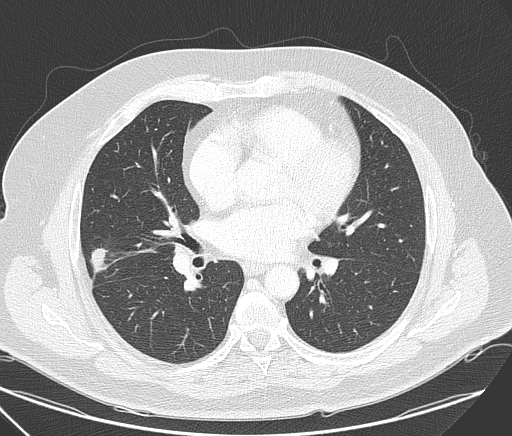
CT of the lungs, contrast-enhanced, transverse slice, lung window settings.
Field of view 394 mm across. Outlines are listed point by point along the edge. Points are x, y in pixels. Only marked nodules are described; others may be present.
Solid pulmonary nodule in the mid zone of the right lung, in contact with the chest wall pleura, about 22 x 17 mm. Its edge follows 108,250 103,248 98,248 91,252 90,262 93,267 94,275 107,268 108,265 104,260 105,253 108,252.